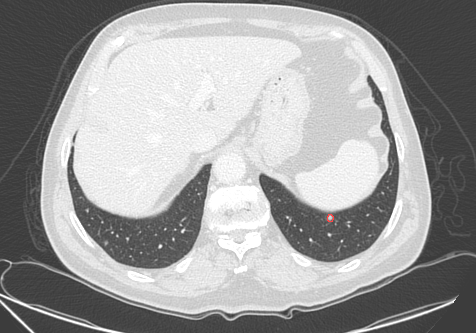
Thoracic CT, contrast-enhanced, axial image, lung window.
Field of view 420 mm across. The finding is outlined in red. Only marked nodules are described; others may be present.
There is a nodule in the left basal lung, posterior, measuring about 5 mm.